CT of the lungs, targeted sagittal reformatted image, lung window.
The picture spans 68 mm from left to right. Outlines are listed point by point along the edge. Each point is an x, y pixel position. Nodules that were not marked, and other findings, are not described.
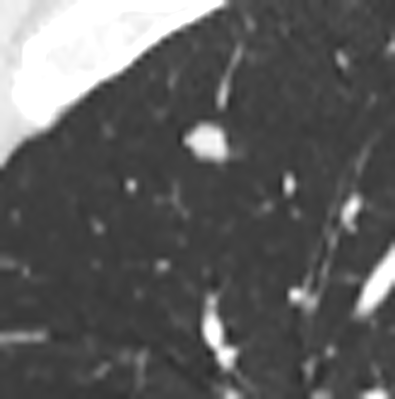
There is a solid nodule in the lung, measuring about 8 mm. Its outline runs through 196,124 191,136 194,156 227,158 224,126.